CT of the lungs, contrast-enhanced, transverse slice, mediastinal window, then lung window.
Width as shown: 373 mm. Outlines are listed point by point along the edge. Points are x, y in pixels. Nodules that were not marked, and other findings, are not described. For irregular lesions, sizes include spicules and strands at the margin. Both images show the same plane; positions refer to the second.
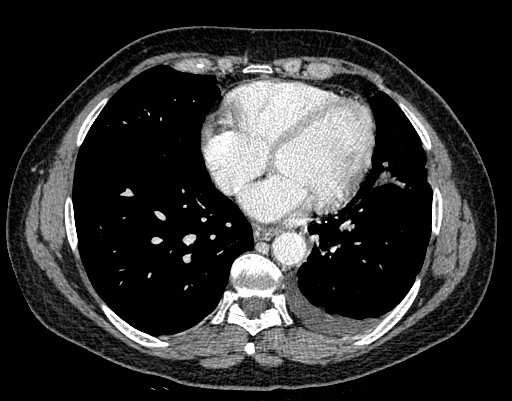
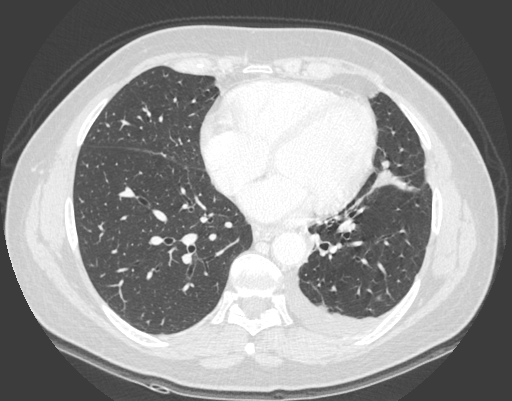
Group of merging nodules or irregular mass in the left lower lung, about 36 x 22 mm. On the soft-tissue window it remains visible, about 10 HU. Outline: (372, 188) (376, 189) (393, 185) (403, 191) (421, 190) (399, 179) (389, 170) (385, 169) (390, 164) (388, 161) (381, 163) (384, 170) (379, 172) (377, 180).